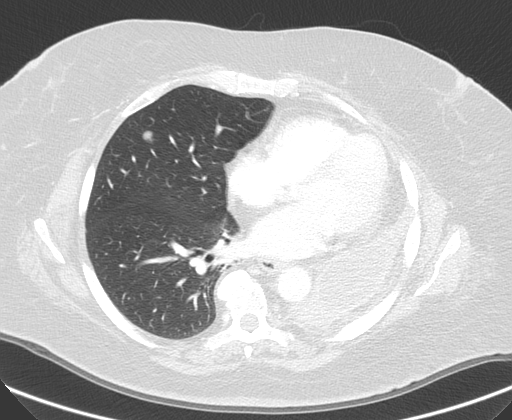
Chest CT, contrast-enhanced, axial slice, lung window (level -600, width 1500 HU).
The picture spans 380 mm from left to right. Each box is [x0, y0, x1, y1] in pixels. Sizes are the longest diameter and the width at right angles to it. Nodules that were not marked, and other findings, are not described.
This slice shows a solid nodule of about 0.9 x 0.7 cm in the right lung, anteriorly. Its bounding box is [143, 131, 152, 140].